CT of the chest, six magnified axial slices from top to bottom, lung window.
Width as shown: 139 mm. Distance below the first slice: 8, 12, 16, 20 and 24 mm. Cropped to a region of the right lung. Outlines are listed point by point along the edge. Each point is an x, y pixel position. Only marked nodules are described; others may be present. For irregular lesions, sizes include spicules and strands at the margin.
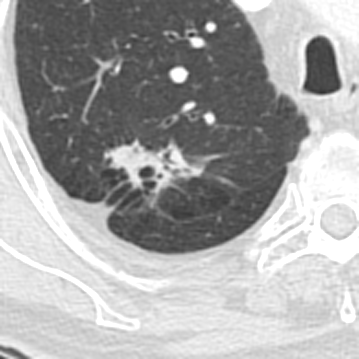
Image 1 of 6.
This slice shows a mass of about 38 by 21 mm in the right lung. Outline: 107,152 112,167 136,189 146,186 145,168 155,173 155,192 175,179 202,172 175,142 157,150 134,140.
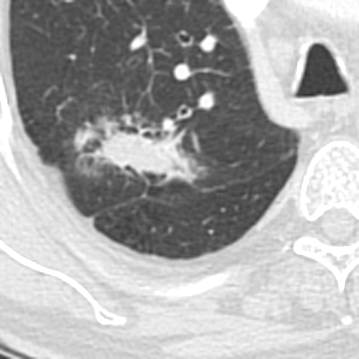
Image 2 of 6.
The mass measures about 52 by 24 mm here. Outline: 77,129 77,150 98,141 93,156 126,172 162,174 189,185 203,172 179,150 176,136 130,131 141,112 97,116.
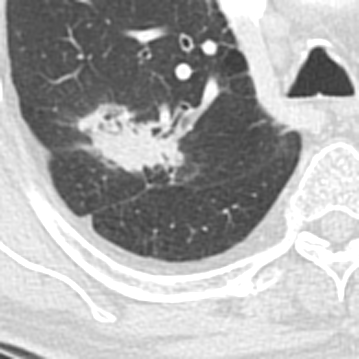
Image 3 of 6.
At this level it is about 43 by 23 mm. Its outline runs through 79,123 83,136 102,157 130,172 172,168 183,162 183,154 174,136 154,133 154,123 138,120 128,109 102,105.
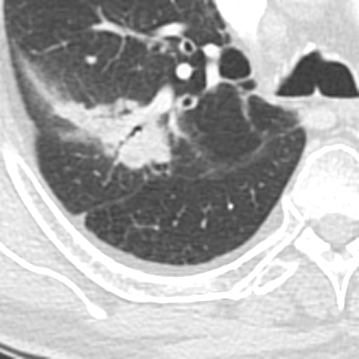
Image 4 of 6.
About 49 by 26 mm here. Its edge follows 55,106 57,117 68,126 59,132 64,139 83,146 102,146 133,168 161,165 170,157 165,127 147,103 120,99 110,105 86,107 82,103.
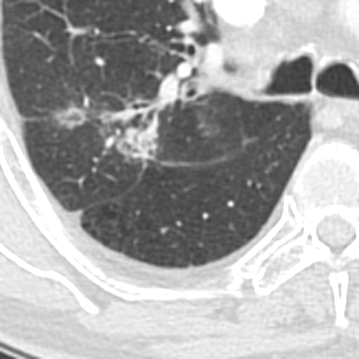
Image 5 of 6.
The mass measures about 44 by 28 mm here. Its edge follows 157,157 161,99 135,96 115,109 69,105 53,114 66,128 133,119 136,122 114,147 130,163 152,163.
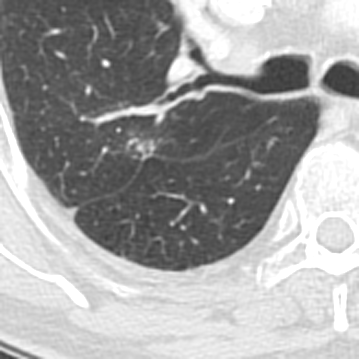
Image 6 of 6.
At this level it is about 11 by 10 mm. Its edge follows 134,138 131,142 132,150 141,161 147,161 154,154 159,141 152,138.
Conclusion: Mass in the right lung, up to 52 mm on these images.